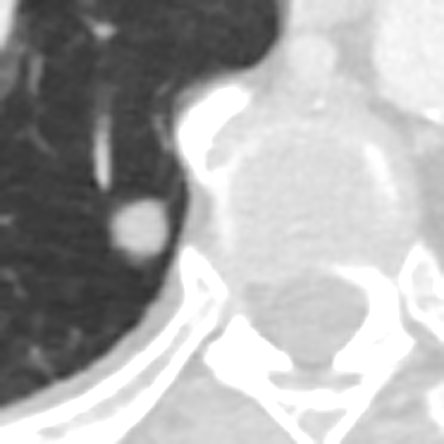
Thoracic CT, series of seven enlarged axial images, cranial to caudal, lung window.
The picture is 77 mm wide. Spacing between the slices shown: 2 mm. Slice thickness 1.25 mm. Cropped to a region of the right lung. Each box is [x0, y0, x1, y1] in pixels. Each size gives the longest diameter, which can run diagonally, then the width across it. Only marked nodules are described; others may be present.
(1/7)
This slice shows a solid nodule of about 1.2 x 1.0 cm in the right lung. It lies within [115, 201, 171, 266].
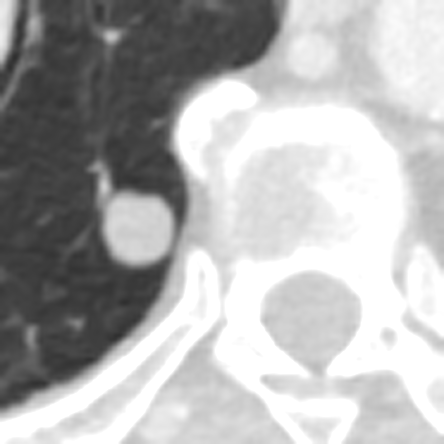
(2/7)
Solid nodule in the right lung, about 1.6 x 1.4 cm. Location on the image: [100, 186, 180, 271].
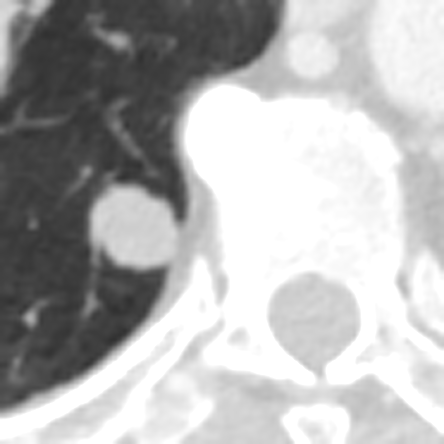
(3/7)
A solid nodule is seen in the right lung; it measures about 1.7 x 1.6 cm on this slice. Location on the image: [91, 181, 180, 271].
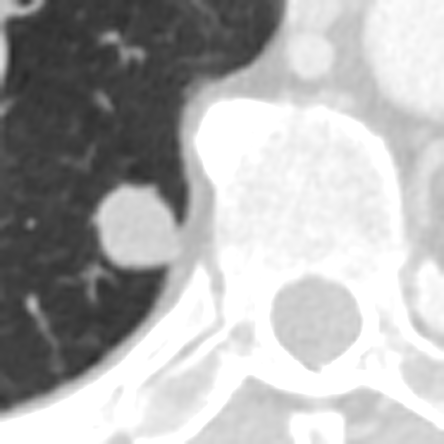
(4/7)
This slice shows a round solid nodule of about 1.6 x 1.4 cm in the right lung. It lies within [95, 186, 180, 271].
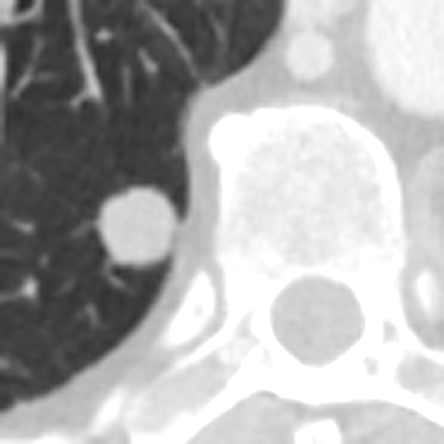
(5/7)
There is a round solid nodule in the right lung, measuring about 1.6 x 1.4 cm. Its bounding box is [100, 186, 176, 276].
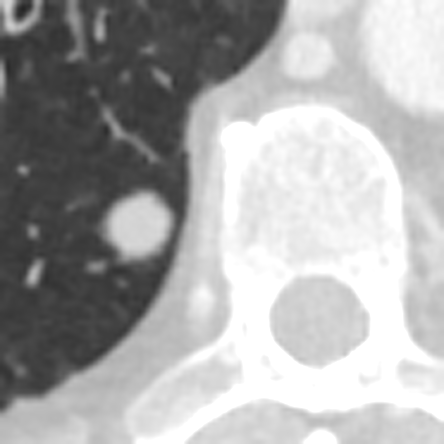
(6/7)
Solid nodule in the right lung, about 1.3 x 1.2 cm. Location on the image: [101, 191, 175, 262].
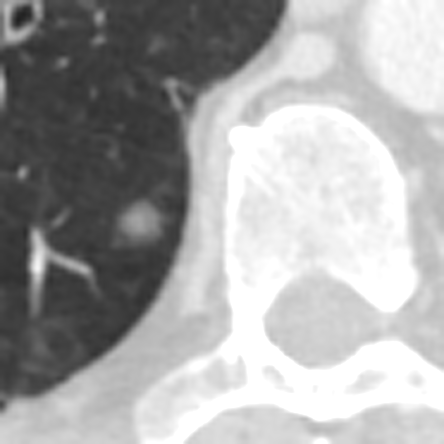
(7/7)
There is a solid nodule in the right lung, measuring about 0.8 x 0.7 cm. It is larger on the slices above. It lies within [119, 201, 166, 238].
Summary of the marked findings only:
Solid nodule in the right lung. It is 1.7 x 1.6 cm at its widest and spans 14 mm craniocaudally.